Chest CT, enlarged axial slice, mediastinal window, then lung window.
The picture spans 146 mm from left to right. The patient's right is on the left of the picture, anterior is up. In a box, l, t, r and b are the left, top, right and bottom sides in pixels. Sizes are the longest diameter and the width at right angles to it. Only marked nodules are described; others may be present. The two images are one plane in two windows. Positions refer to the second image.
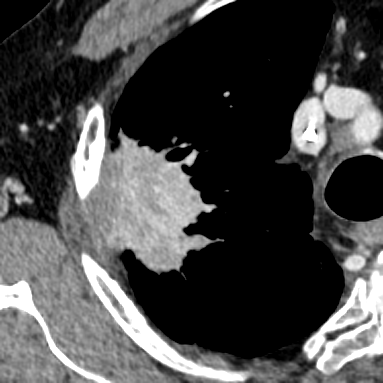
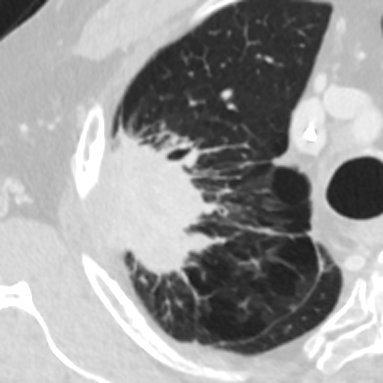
FINDINGS: There is an irregular solid mass in the lung, against the costal pleura, measuring about 5.8 x 4.2 cm. It is of soft-tissue attenuation, about 100 HU. Position: l=106, t=131, r=216, b=275.
IMPRESSION: 5.8 cm solid mass in the lung.